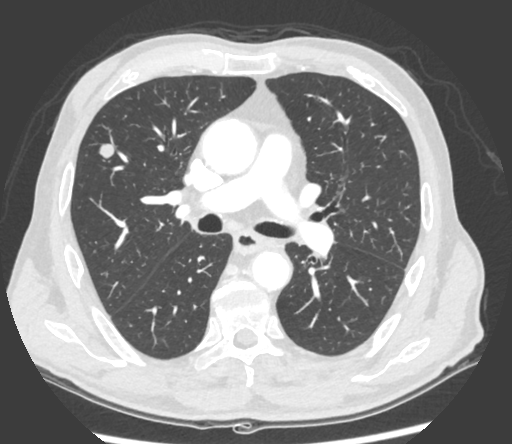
Thoracic CT with intravenous contrast, an overview slice, then enlarged views.
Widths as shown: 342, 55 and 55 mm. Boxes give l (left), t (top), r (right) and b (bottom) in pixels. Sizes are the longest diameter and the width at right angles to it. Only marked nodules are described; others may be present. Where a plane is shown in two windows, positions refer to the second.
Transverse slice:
This slice shows a rounded solid nodule of about 1.0 x 1.0 cm in the right mid zone, anterior. Its bounding box is l=100, t=144, r=114, b=158.
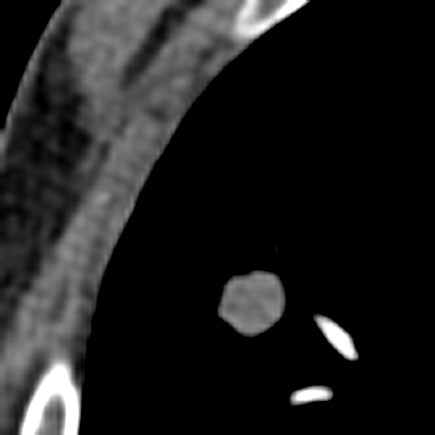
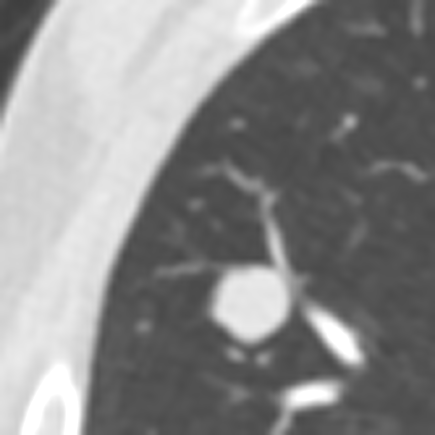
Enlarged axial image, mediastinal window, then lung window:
About 1.0 x 1.0 cm here. It lies within l=215, t=267, r=292, b=345.
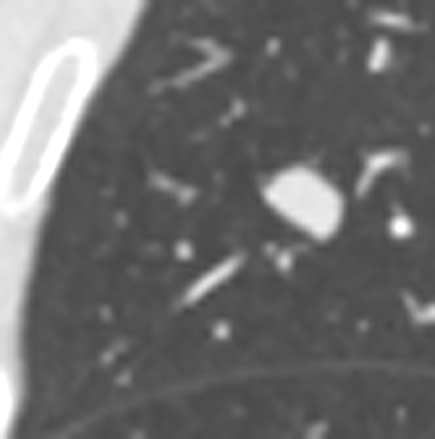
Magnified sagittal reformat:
About 1.2 x 0.8 cm here. Position: l=264, t=165, r=344, b=234.
IMPRESSION: Solid nodule in the mid zone of the right lung. It is 1.0 x 1.0 cm at its widest and spans 9 mm craniocaudally.